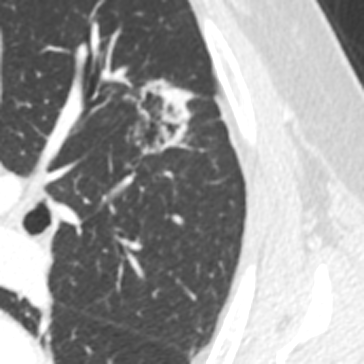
Thoracic CT, series of five magnified axial images, cranial to caudal, lung window settings.
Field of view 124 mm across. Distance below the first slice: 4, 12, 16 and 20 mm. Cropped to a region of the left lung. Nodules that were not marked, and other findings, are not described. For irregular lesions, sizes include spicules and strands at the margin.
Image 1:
Solid mass in the left lung, about 25 by 18 mm.
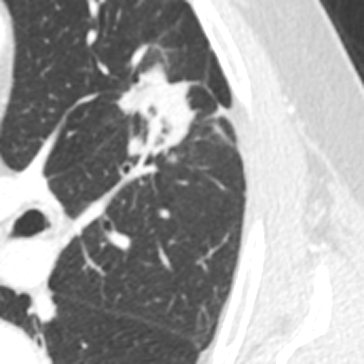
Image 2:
This slice shows a solid mass of about 30 by 25 mm in the left lung.
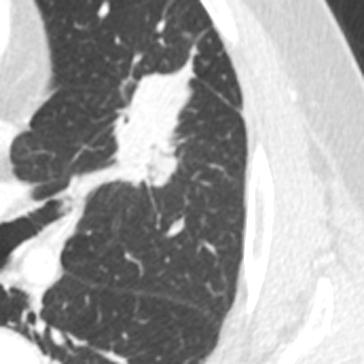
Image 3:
An irregularly shaped solid mass is seen in the left lung; it measures about 47 by 26 mm on this slice.
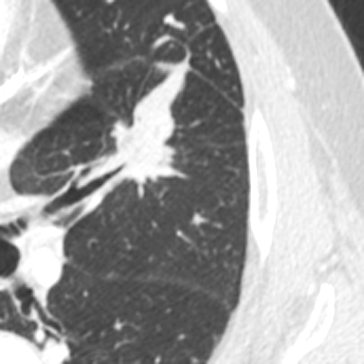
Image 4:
A solid mass is seen in the left lung; it measures about 54 by 25 mm on this slice. It is dense throughout, with no ground-glass part.
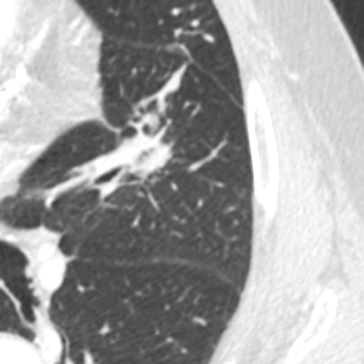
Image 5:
Solid mass in the left lung, about 16 by 13 mm.
IMPRESSION: Solid mass in the left lung, up to 54 mm on these images.